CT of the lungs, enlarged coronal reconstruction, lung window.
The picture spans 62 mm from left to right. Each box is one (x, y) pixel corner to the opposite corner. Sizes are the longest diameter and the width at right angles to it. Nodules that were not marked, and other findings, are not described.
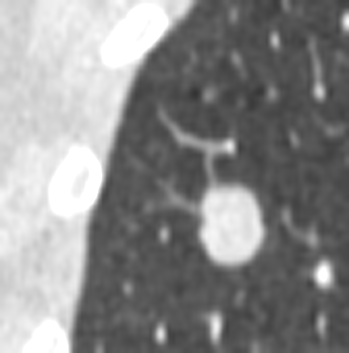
Description: Solid nodule in the lung, about 16 by 12 mm. It is dense throughout, with no ground-glass part. Position: (201, 185) to (264, 268).
IMPRESSION: Solid nodule in the lung, 16 mm.